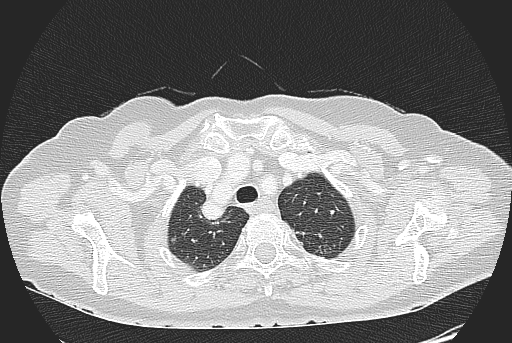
CT of the lungs, contrast-enhanced, five axial slices from top to bottom, lung window (level -500, width 1500 HU).
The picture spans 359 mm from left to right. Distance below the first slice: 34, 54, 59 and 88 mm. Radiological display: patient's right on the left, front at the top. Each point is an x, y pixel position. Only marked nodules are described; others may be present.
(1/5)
No nodule is marked on this slice.
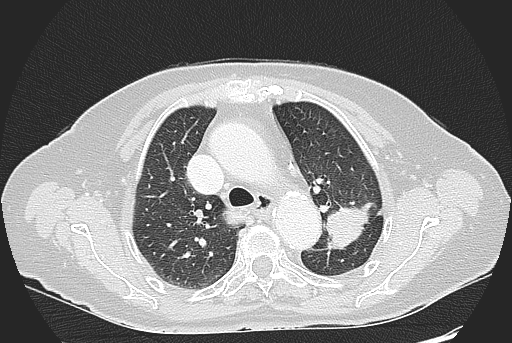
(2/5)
There is a solid mass in the left upper lobe, against the mediastinum or hilum, measuring about 36 x 26 mm. It is dense throughout, with no ground-glass part. Location on the image: (344, 227).
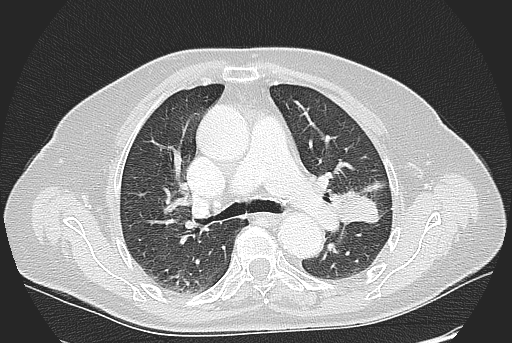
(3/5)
At this level it is about 38 x 24 mm. Location on the image: (350, 207).
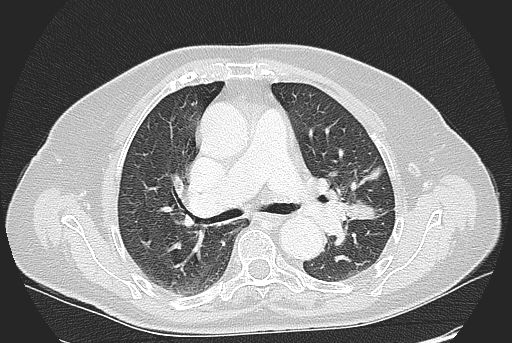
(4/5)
The mass measures about 20 x 13 mm here. Location on the image: (358, 212).
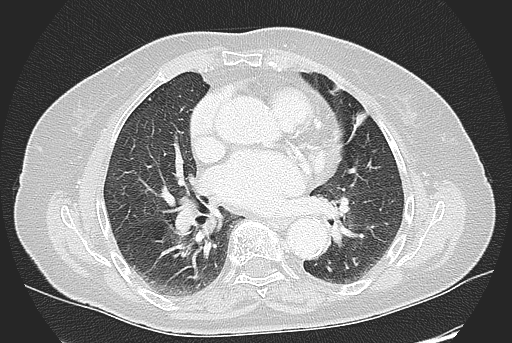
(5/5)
No marked nodule on this slice.
IMPRESSION: Solid mass in the left upper lobe, up to 38 mm on these images.